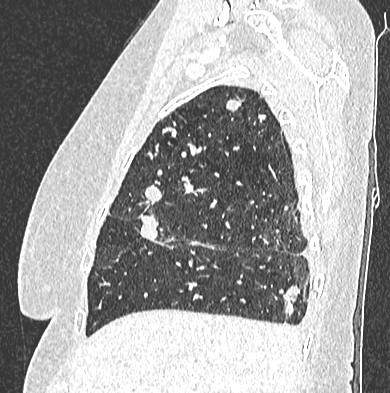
Chest CT with intravenous contrast, sagittal reformat, lung window.
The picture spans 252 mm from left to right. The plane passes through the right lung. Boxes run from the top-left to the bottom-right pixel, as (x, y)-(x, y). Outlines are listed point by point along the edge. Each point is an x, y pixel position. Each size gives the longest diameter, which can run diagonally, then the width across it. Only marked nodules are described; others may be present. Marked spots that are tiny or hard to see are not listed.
- Findings: This plane shows at least eight nodules. (1) 18 x 14 mm solid nodule in the right lung, anteriorly, outline (141, 214) (140, 216) (143, 221) (141, 233) (143, 236) (148, 237) (149, 239) (156, 237) (156, 228) (159, 223) (155, 220) (154, 214). (2) 11 x 10 mm nodule in the right mid zone, anterior, outline (148, 187) (145, 191) (146, 197) (148, 200) (155, 202) (160, 198) (160, 190) (157, 187). (3) 4 mm solid nodule in the right lung, at (160, 171). (4) 3 mm nodule in the right upper lung, anterior, at (164, 131). (5) Nodule, 6 x 4 mm, in the right upper zone, anterior, within (171, 130)-(177, 140). (6) Nodule, 11 x 9 mm, in the right upper lung, outline (229, 99) (226, 104) (226, 109) (237, 110) (241, 105) (241, 102) (238, 99). (7) 6 mm nodule in the right upper zone, posteriorly, within (259, 113)-(267, 121). (8) Nodule, 3 mm, in the right mid lung, posterior, at (285, 207).
- Impression: Multiple pulmonary nodules, up to 18 mm here.